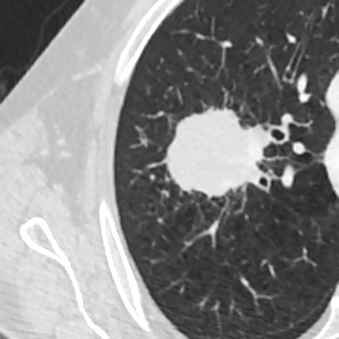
Thoracic CT, magnified axial image, lung window.
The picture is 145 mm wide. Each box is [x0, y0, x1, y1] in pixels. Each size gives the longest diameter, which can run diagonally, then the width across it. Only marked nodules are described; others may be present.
On this image: There is a solid mass in the lung, away from the chest wall, measuring about 47 by 37 mm. It is of uniform soft-tissue density and hides the vessels within it. It lies within [166, 109, 273, 195].